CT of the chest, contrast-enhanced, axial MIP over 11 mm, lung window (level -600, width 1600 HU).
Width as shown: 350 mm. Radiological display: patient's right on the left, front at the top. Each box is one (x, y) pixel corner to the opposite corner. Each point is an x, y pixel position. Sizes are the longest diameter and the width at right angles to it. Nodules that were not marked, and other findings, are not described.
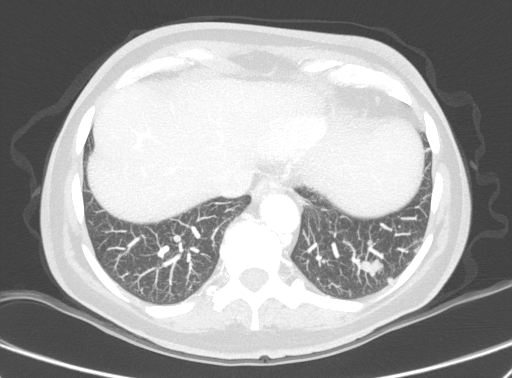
FINDINGS: There are five pulmonary nodules on this projection. (1) Nodule, 6 mm, in the right lower lung, within (174, 235) to (181, 242). (2) 3 mm nodule in the left lower zone, posteriorly, at (323, 262). (3) Nodule, 5 mm, in the lower zone of the left lung, at (370, 243). (4) Solid nodule, 18 x 13 mm, in the left lower lobe, posterior, within (358, 259) to (383, 277). (5) 6 mm nodule in the left lower lung, posteriorly, within (386, 277) to (394, 285).
Impression: Five pulmonary nodules in both lungs, the largest 18 mm on this projection.